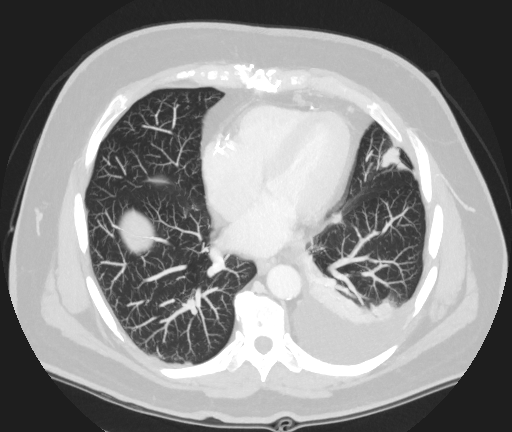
Chest CT with intravenous contrast, 10 mm axial MIP, lung window (level -450, width 1500 HU).
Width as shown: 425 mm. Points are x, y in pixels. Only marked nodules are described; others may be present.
Solid pulmonary nodule in the left lower zone, anterior, about 21 by 18 mm. Location on the image: (392, 157).